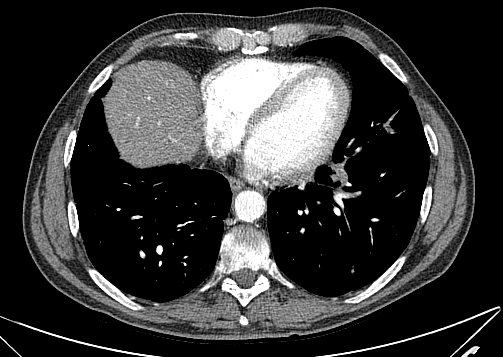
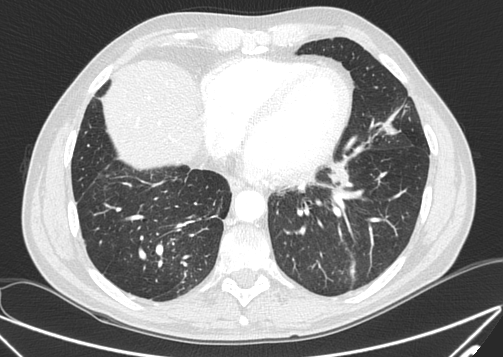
Thoracic CT, contrast-enhanced, transverse slice at the level of the lower lung zones, shown in a soft-tissue window and a lung window.
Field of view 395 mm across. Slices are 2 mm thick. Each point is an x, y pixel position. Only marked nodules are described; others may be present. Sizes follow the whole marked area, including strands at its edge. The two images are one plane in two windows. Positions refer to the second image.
Solid mass in the lower zone of the left lung, about 3.5 x 2.5 cm. It is dense throughout, with no ground-glass part. On the soft-tissue window it remains visible, about 40 HU. Position: (339, 174).